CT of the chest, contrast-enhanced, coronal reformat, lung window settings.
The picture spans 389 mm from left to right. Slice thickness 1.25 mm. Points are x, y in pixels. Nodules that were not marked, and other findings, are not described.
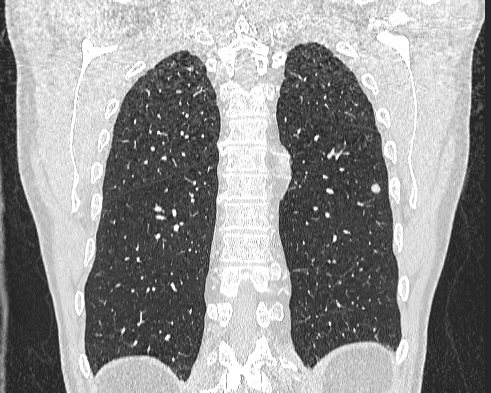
On this image: This plane shows a solid nodule of about 8 mm in the left mid zone. Location on the image: (375, 188).